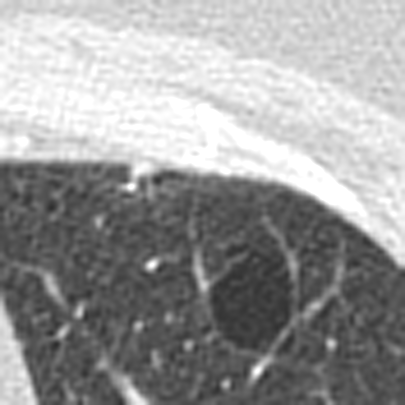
Chest CT, series of three magnified axial images, cranial to caudal, lung window.
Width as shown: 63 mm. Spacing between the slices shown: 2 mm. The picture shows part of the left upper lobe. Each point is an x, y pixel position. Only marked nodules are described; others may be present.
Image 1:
A pulmonary nodule is seen in the left upper lobe; it measures about 0.6 x 0.3 cm on this slice. It lies at (142, 170).
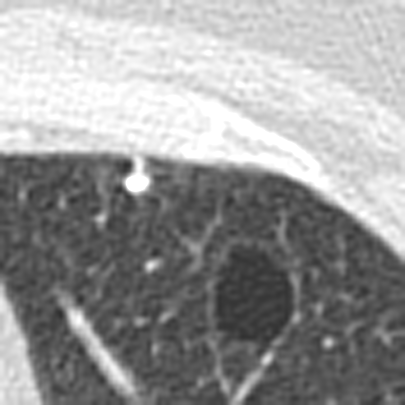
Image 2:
Pulmonary nodule in the left upper lobe, abutting the pleura, about 0.5 x 0.4 cm. It lies at (139, 186).
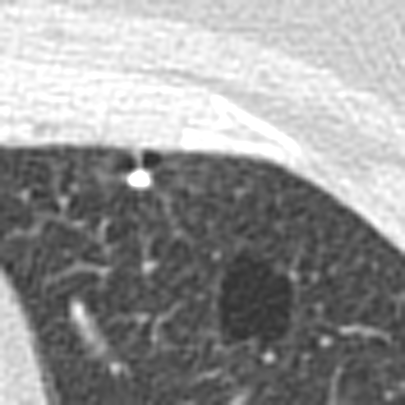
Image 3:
Pulmonary nodule in the left upper lobe, abutting the pleura, about 0.5 x 0.4 cm. Position: (142, 181).
Conclusion: Pulmonary nodule in the left upper lobe, up to 0.6 cm on these images.